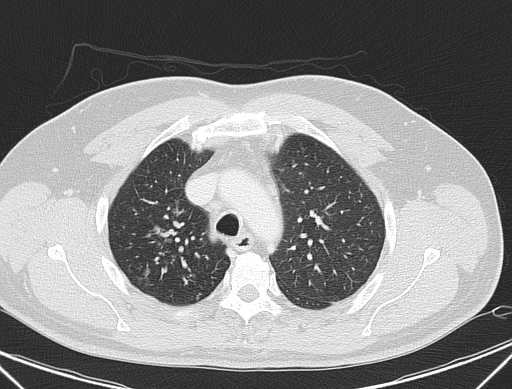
Chest CT, six axial slices from top to bottom, lung window settings.
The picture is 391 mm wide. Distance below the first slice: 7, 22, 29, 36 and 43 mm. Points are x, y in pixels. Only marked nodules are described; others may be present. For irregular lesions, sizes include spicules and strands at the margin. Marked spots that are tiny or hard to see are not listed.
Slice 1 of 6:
At least three nodules are seen on this slice. (1) 6 by 4 mm lung nodule in the right upper lung, posteriorly, at (148, 272). (2) 5 mm lung nodule in the upper zone of the right lung, posteriorly, surrounded by aerated lung, at (163, 271). (3) Lung nodule, 7 by 4 mm, in the upper zone of the right lung, posterior, at (198, 298).
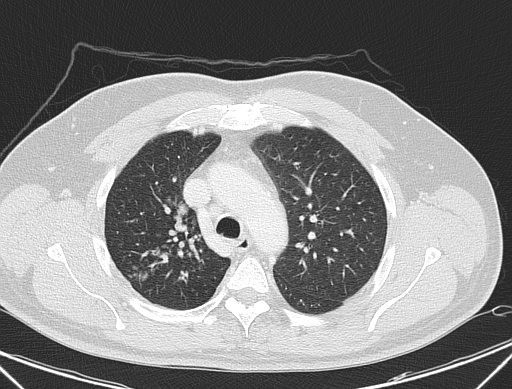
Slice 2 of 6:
This slice shows at least five nodules. (1) Lung nodule, 6 by 3 mm, in the right upper lung, posterior, subpleural, at (131, 276). (2) 5 mm lung nodule in the right upper lung, posterior, close to the pleura, at (134, 268). (3) Lung nodule, 7 by 4 mm, in the upper zone of the right lung, posteriorly, at (145, 276). (4) Irregular nodule or cluster of touching nodules, 23 by 10 mm, in the right upper lobe, at (182, 211). (5) 5 mm lung nodule in the right upper lung, at (191, 241).
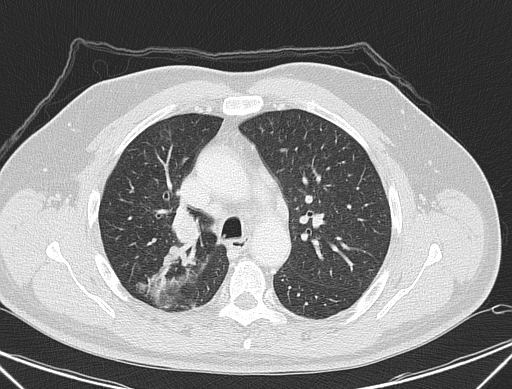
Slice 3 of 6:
This slice shows a solid lung nodule of about 28 by 20 mm in the right upper lobe. Position: (186, 227).
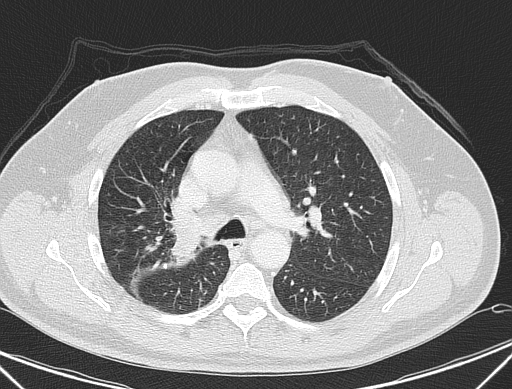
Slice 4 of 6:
A solid mass is seen in the right upper lobe, abutting the mediastinal or hilar structures; it measures about 46 by 30 mm on this slice. It is dense throughout, with no ground-glass part. Location on the image: (189, 228).
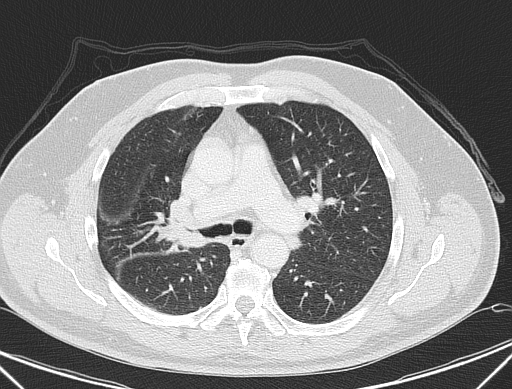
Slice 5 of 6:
This slice shows an irregular mass or group of merging nodules of about 43 by 40 mm in the right upper lobe, abutting the mediastinal or hilar structures. Location on the image: (182, 230).
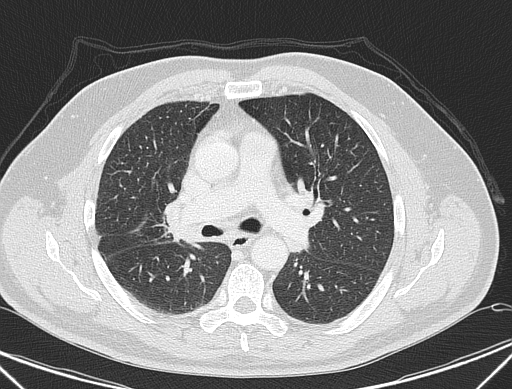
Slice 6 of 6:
Irregular mass or group of merging nodules in the right upper lobe, about 37 by 21 mm. Location on the image: (179, 232).
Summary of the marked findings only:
Multiple pulmonary lesions in the right lung.